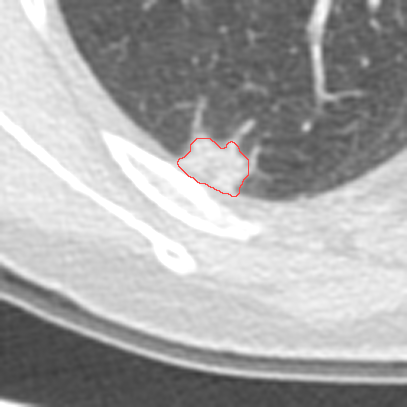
CT of the chest, enlarged transverse slice, lung window.
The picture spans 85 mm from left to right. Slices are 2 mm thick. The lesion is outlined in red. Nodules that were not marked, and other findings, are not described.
{"findings": "A solid nodule is seen in the lung; it measures about 1.4 x 1.1 cm on this slice."}